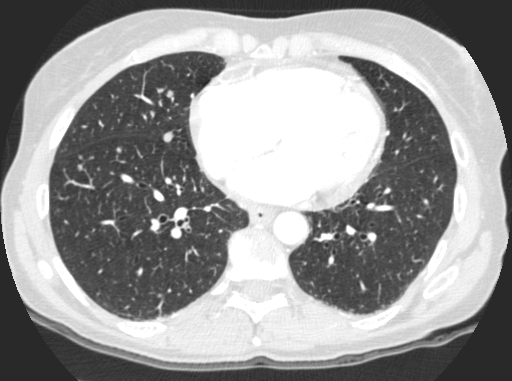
Thoracic CT with intravenous contrast, series of six axial images, cranial to caudal, lung window settings.
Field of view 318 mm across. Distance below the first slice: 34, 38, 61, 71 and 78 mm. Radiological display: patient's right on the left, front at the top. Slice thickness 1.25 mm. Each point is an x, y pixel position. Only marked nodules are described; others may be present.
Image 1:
There is a solid nodule in the right lower lung, away from the chest wall, measuring about 0.8 x 0.6 cm. It is of uniform soft-tissue density and hides the vessels within it. Position: (168, 136).
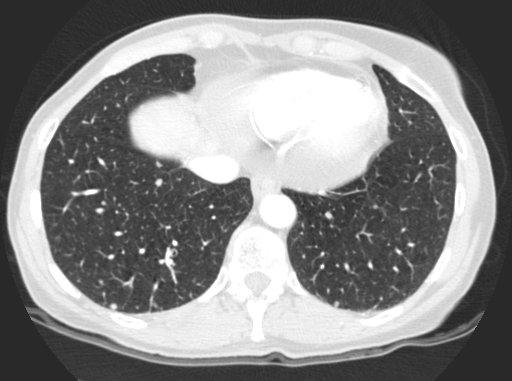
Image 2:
Four nodules are seen on this slice. (1) 0.4 x 0.4 cm nodule in the right lower lung, posterior, abutting the pleura, at (113, 306). (2) Nodule, 0.5 x 0.4 cm, in the lower zone of the right lung, away from the chest wall, at (159, 182). (3) 0.6 x 0.4 cm nodule in the lower zone of the left lung, away from the chest wall, at (328, 214). (4) 0.3 x 0.3 cm nodule in the left lower lung, posteriorly, abutting the pleura, at (337, 304).
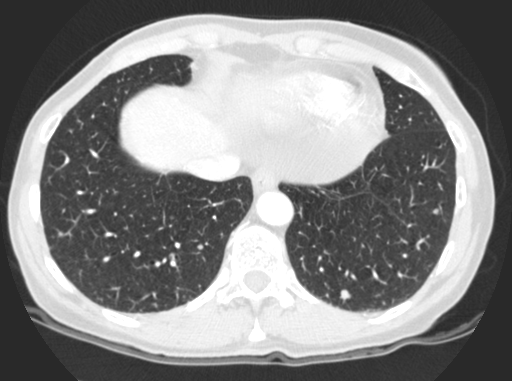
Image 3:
Solid nodule in the left lower lobe, posterior, subpleural, about 0.6 x 0.6 cm. Location on the image: (344, 294).
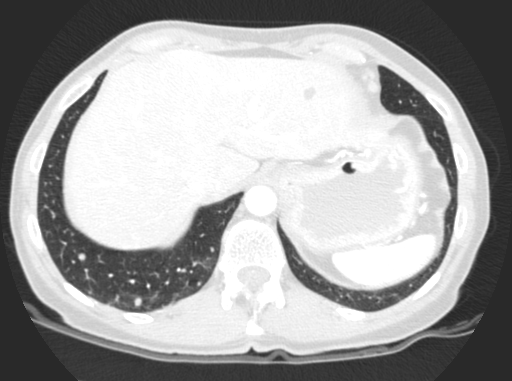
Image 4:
Two nodules are seen on this slice. (1) 0.5 x 0.4 cm nodule in the lower zone of the right lung, posterior, at (81, 256). (2) 0.5 x 0.4 cm nodule in the right lower lung, posterior, peripheral, at (138, 303).
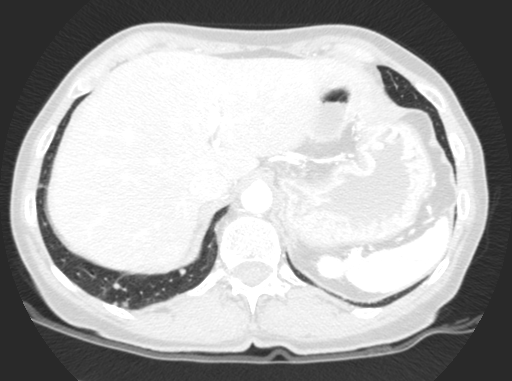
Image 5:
Nodule in the right lower lung, posteriorly, about 0.4 x 0.4 cm. It lies at (182, 272).
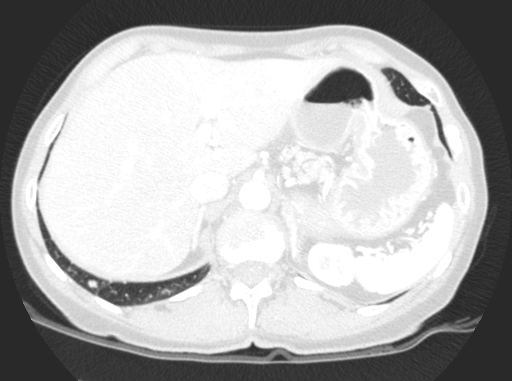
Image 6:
This slice shows a nodule of about 0.6 x 0.5 cm in the right lower lung, peripheral. Distance to the pleura is about 2 mm. It lies at (92, 284).
Summary: Multiple pulmonary nodules in both lungs.